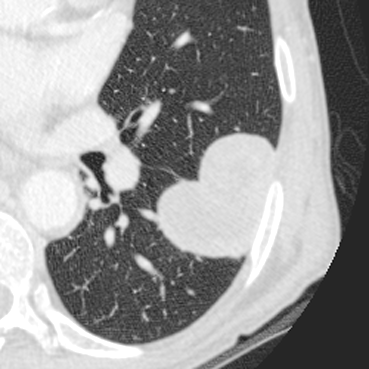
Chest CT, magnified transverse slice, lung window.
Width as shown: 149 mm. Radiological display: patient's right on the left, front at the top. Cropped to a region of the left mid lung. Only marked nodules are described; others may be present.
- Findings: Solid mass in the left mid lung, abutting the pleura, about 5.7 x 4.4 cm.
- Impression: Left mid lung: solid mass, 5.7 cm.